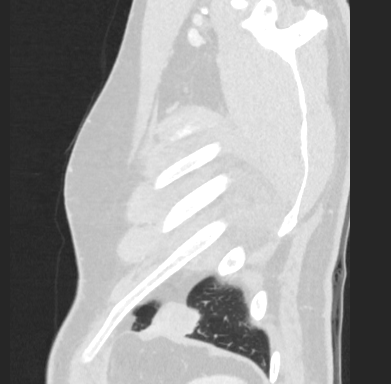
CT of the lungs, sagittal reformat, lung window.
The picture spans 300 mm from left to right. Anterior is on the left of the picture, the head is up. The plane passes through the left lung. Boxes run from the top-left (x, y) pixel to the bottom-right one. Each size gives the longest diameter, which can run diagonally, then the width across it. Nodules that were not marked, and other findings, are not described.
{"findings": "This plane shows a solid mass of about 4.6 x 2.7 cm in the left basal lung, anteriorly.", "appearance": "It is of uniform soft-tissue density and hides the vessels within it.", "position": "(142, 305) to (198, 336).", "impression": "Solid mass in the left basal lung, 4.6 cm."}